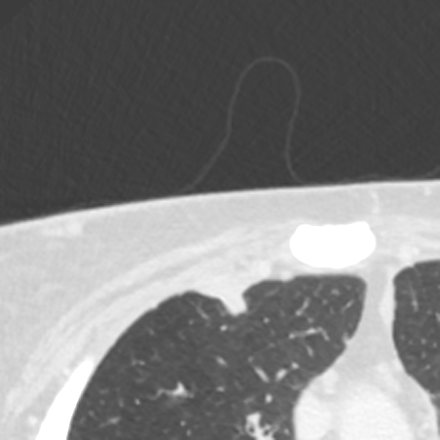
Chest CT, series of four enlarged axial images, cranial to caudal, lung window.
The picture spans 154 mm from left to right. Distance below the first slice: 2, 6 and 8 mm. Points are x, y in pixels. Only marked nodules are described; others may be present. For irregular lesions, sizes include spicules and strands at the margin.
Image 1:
This slice shows a solid nodule of about 12 by 8 mm in the lung.
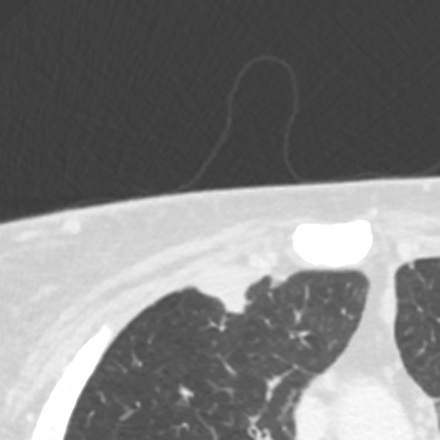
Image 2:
Irregular mass or group of merging nodules in the lung, in contact with the chest wall pleura, about 34 by 16 mm. It is dense throughout, with no ground-glass part.
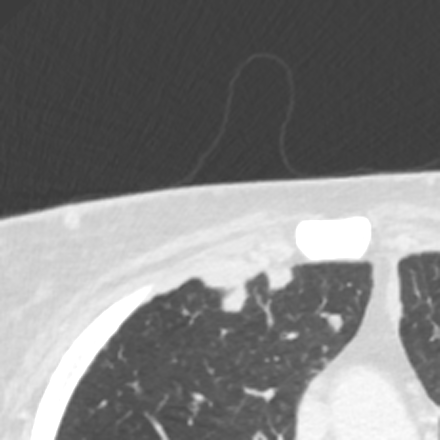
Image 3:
This slice shows at least two lesions. (1) 33 by 17 mm irregular mass or group of merging nodules, against the costal pleura, at (233, 282). (2) Nodule, 8 by 5 mm, at (336, 320).
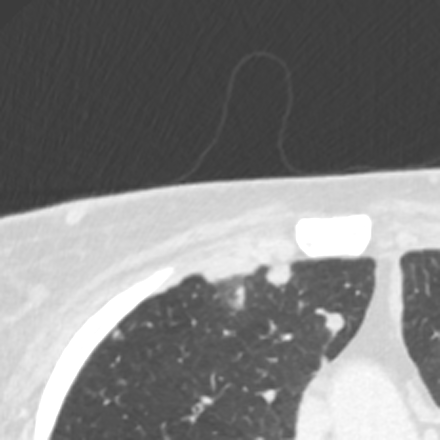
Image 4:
At least four lesions are seen on this slice. (1) Nodule, 5 mm, at (118, 335). (2) Solid nodule, 9 by 6 mm, against the costal pleura, at (239, 302). (3) Elongated, band-like lesion, 33 by 9 mm, against the costal pleura, at (279, 275). (4) 8 by 6 mm nodule, at (336, 322).
IMPRESSION: Multiple pulmonary lesions.